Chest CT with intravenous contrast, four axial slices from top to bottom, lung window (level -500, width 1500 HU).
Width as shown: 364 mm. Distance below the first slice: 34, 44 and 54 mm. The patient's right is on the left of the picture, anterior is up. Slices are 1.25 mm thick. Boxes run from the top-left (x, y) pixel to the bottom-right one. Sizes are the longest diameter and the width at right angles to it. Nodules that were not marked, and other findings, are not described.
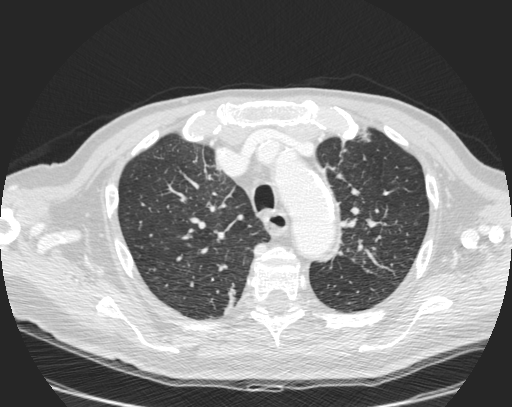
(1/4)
No marked nodule on this slice.
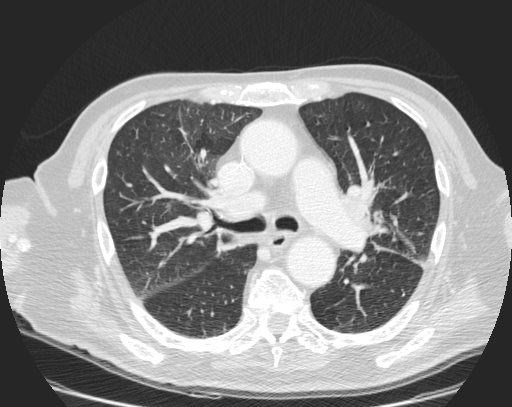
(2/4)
This slice shows a solid nodule of about 2.8 x 1.9 cm in the left mid lung. Its bounding box is (342, 197) to (371, 228).
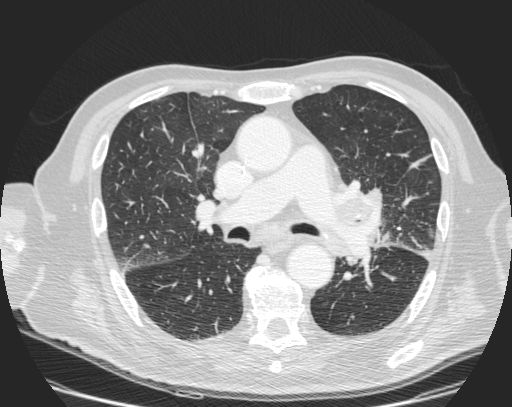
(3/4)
A solid nodule is seen in the left mid zone; it measures about 2.6 x 2.0 cm on this slice. Its bounding box is (337, 199) to (373, 226).
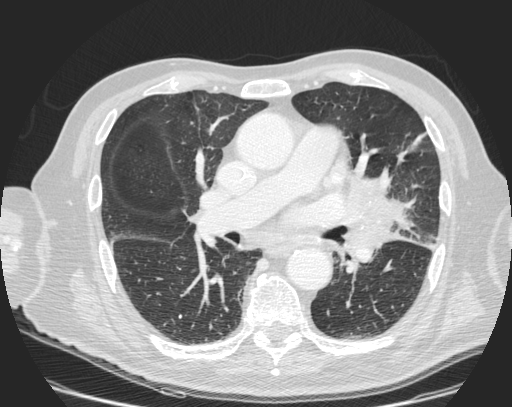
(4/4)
Solid lung mass in the mid zone of the left lung, about 5.8 x 4.9 cm. It lies within (342, 176) to (411, 257).
Summary: Solid lung mass in the mid zone of the left lung, up to 5.8 cm on these images.